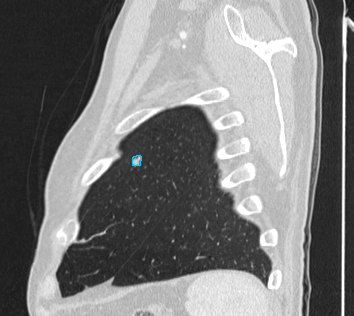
CT of the lungs, contrast-enhanced, sagittal reconstruction, lung window settings.
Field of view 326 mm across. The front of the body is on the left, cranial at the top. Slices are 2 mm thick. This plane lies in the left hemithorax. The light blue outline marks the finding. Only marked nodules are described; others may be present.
Findings: There is a solid pulmonary nodule in the mid zone of the left lung, measuring about 9 mm.
IMPRESSION: Solid pulmonary nodule in the left mid zone, mean diameter 8 mm.